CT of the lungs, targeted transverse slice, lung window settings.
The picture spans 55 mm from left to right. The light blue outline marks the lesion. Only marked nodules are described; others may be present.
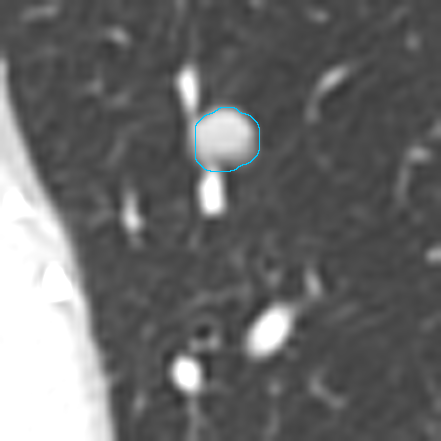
Findings: Solid nodule in the lung, away from the chest wall, about 8 mm.